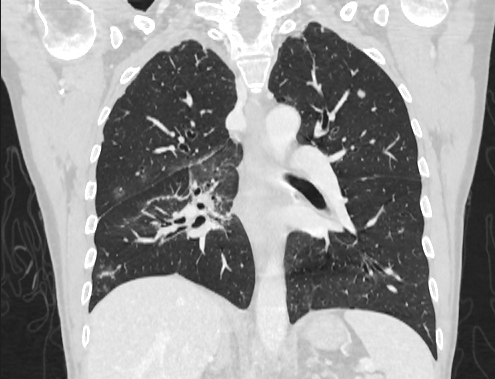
Chest CT, contrast-enhanced, coronal reformat, lung window.
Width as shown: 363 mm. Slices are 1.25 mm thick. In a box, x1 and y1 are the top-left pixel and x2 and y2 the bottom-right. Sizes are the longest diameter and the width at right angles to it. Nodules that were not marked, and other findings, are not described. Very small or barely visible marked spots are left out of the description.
FINDINGS: There is a solid nodule in the left upper lobe, measuring about 7 mm. Position: x1=358 y1=90 x2=365 y2=98.
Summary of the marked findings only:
Solid nodule in the left upper lobe, mean diameter 6 mm.